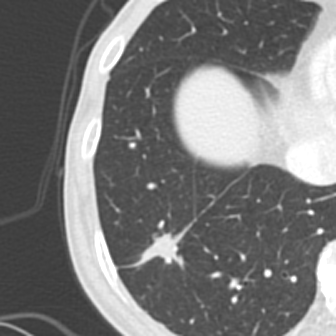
CT of the lungs, magnified axial slice, lung window (level -600, width 1600 HU).
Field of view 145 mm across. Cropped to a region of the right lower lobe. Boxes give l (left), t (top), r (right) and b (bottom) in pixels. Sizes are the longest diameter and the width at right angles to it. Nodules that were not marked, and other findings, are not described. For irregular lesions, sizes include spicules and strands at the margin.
Description: This slice shows a solid nodule of about 2.1 x 1.1 cm in the right lower lobe. Position: l=141, t=235, r=180, b=262.
IMPRESSION: Solid nodule in the right lower lobe, 2.1 cm.